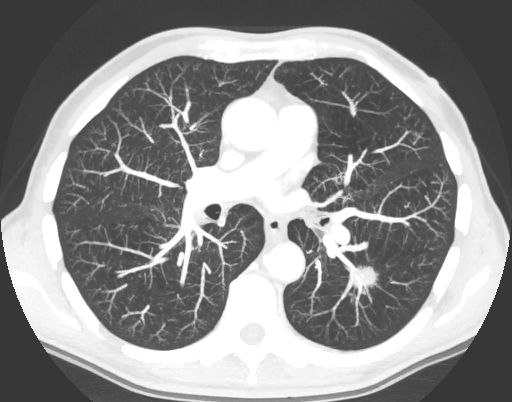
Thoracic CT, axial maximum intensity projection, 11 mm slab, lung window.
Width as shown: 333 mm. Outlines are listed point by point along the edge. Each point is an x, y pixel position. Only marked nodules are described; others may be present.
Solid nodule in the left mid lung, posterior, about 2.0 x 1.8 cm. Its edge follows (371, 265) (361, 265) (360, 263) (353, 269) (350, 274) (350, 283) (352, 287) (359, 292) (364, 289) (367, 290) (372, 288) (378, 282) (379, 273).